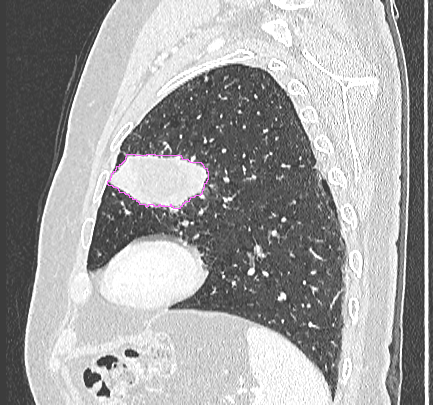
CT of the chest, contrast-enhanced, sagittal reformat, lung window.
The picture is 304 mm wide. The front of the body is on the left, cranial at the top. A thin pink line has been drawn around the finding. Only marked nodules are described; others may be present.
There is a solid mass in the mid lung, anteriorly, measuring about 7.0 x 4.1 cm. It is dense throughout, with no ground-glass part.